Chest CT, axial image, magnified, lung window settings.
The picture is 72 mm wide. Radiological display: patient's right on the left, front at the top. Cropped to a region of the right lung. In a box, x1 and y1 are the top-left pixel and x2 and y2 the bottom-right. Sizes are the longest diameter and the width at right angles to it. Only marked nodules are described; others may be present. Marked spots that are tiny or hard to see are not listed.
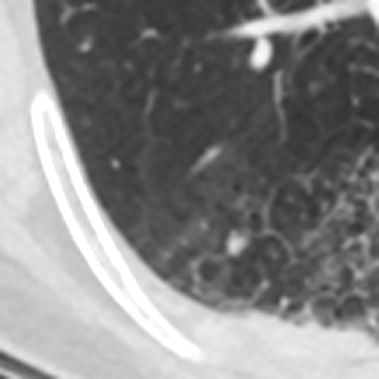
{"findings": "There is a solid nodule in the right lung, measuring about 0.5 x 0.3 cm.", "position": "It lies within x1=230 y1=230 x2=247 y2=257."}